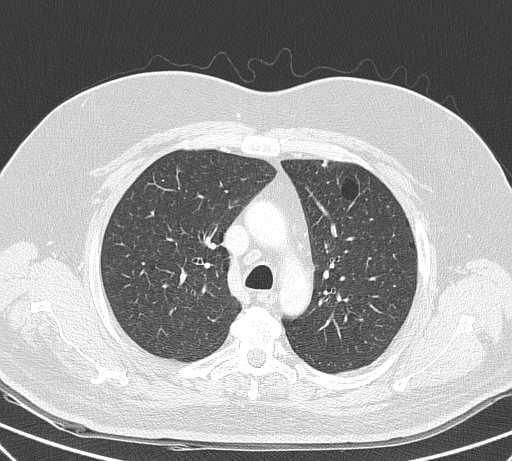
Chest CT with intravenous contrast, four axial slices from top to bottom, lung window.
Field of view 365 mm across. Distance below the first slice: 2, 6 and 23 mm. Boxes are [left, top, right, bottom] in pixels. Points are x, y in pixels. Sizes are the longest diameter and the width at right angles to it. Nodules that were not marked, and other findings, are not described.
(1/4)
A pulmonary nodule is seen in the left upper zone, anterior, against the costal pleura; it measures about 0.6 x 0.4 cm on this slice. It lies within [322, 161, 328, 167].
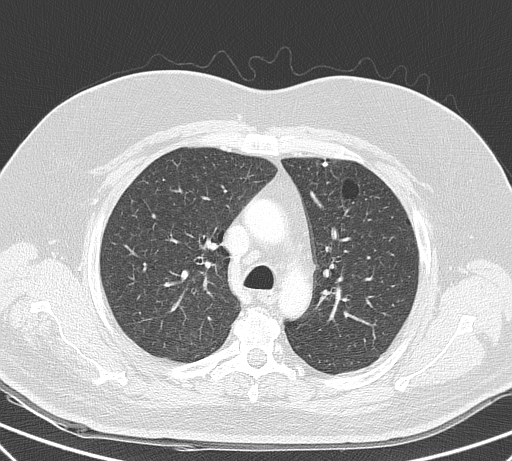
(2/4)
There is a pulmonary nodule in the upper zone of the left lung, anterior, abutting the pleura, measuring about 0.4 x 0.4 cm. Position: (325, 164).
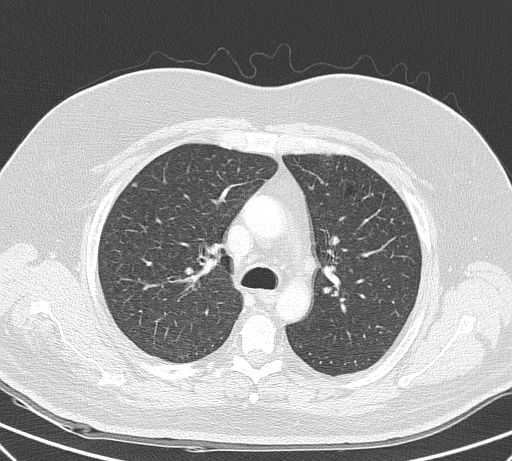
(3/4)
No nodule is marked on this slice.
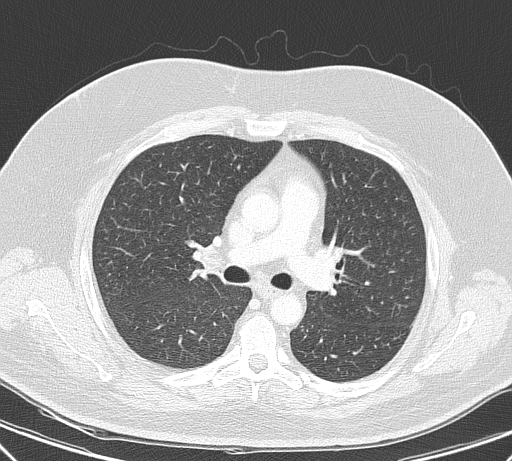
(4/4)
No nodule is marked on this slice.
Conclusion: Pulmonary nodule in the left upper lung. It is 0.6 x 0.4 cm at its widest and spans 6 mm craniocaudally.